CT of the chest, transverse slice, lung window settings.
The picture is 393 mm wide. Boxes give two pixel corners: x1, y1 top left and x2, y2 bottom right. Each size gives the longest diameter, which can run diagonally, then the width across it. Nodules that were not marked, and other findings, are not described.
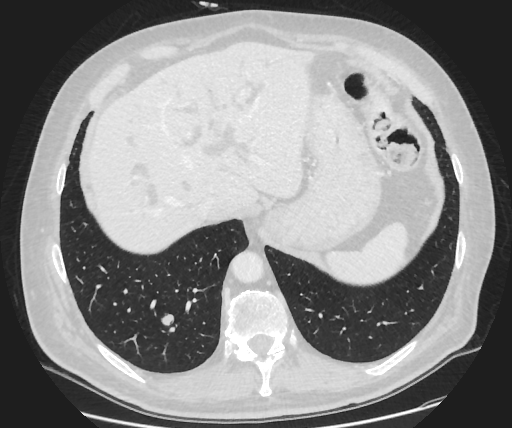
FINDINGS: There is a solid nodule in the lower zone of the right lung, posteriorly, measuring about 1.0 x 0.7 cm. It lies within x1=163 y1=315 x2=174 y2=325.